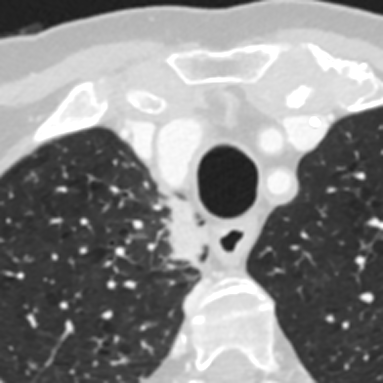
Thoracic CT, series of seven enlarged axial images, cranial to caudal, lung window.
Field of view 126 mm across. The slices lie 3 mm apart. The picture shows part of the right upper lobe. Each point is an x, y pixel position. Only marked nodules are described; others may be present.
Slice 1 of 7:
Solid nodule in the right upper lobe, about 23 x 13 mm.
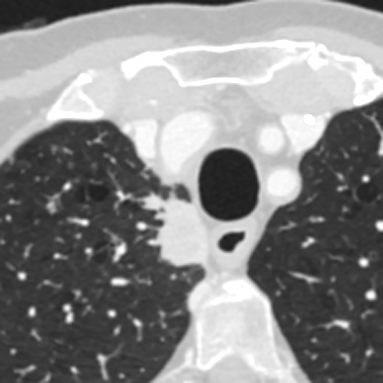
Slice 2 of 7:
There are two pulmonary nodules on this slice. (1) 4 mm nodule in the right lung, at (153, 203). (2) Solid nodule, 24 x 17 mm, in the right upper lobe, against the mediastinum or hilum, at (184, 240).
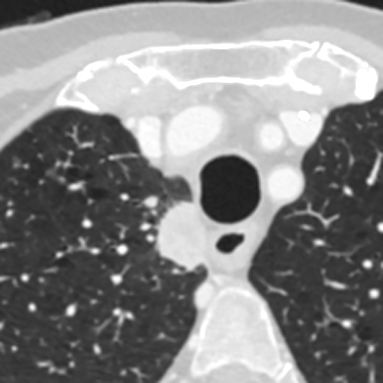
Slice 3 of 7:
Two nodules are seen on this slice. (1) Nodule, 3 mm, in the right lung, at (152, 203). (2) 23 x 16 mm solid nodule in the right upper lobe, against the mediastinum or hilum, at (184, 239).
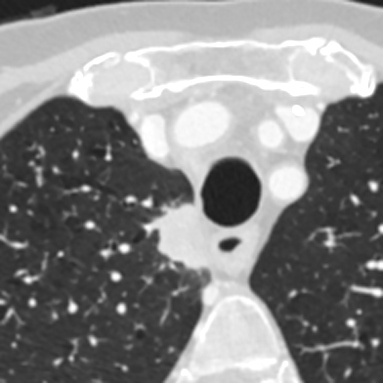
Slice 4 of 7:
Solid nodule in the right upper lobe, abutting the mediastinal or hilar structures, about 22 x 16 mm. It is of uniform soft-tissue density and hides the vessels within it.
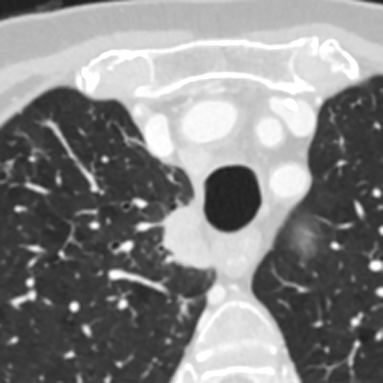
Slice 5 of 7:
This slice shows a solid nodule of about 21 x 14 mm in the right upper lobe, abutting the mediastinal or hilar structures.
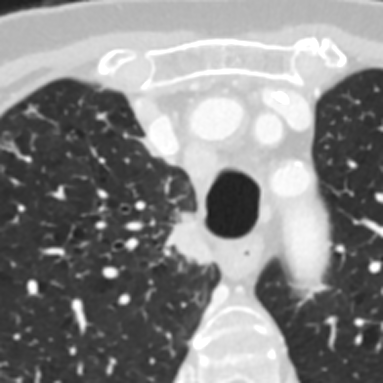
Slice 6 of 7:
There is a solid nodule in the right upper lobe, measuring about 17 x 12 mm.
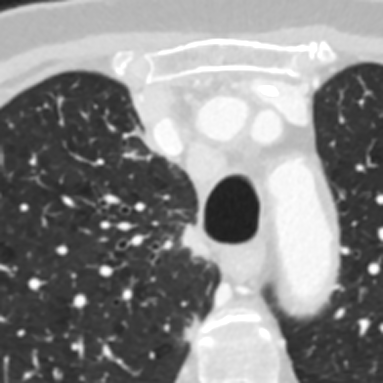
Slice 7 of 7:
A solid nodule is seen in the right upper lobe; it measures about 10 x 6 mm on this slice. It is larger on the slices above.
IMPRESSION: These slices show multiple nodules in the right lung.